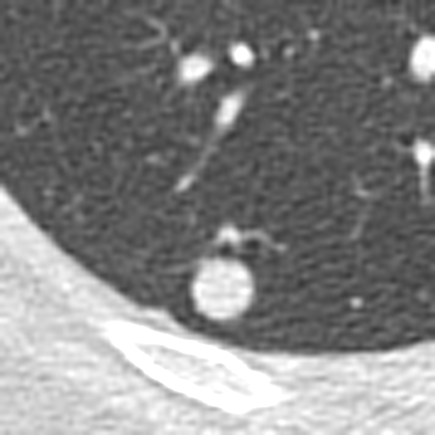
CT of the lungs, axial image, magnified, lung window.
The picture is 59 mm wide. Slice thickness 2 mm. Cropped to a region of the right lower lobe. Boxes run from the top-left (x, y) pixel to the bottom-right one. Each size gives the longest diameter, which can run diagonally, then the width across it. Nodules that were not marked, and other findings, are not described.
A round solid nodule is seen in the right lower lobe; it measures about 9 mm on this slice. It is of uniform soft-tissue density and hides the vessels within it. Location on the image: (196, 259) to (258, 322).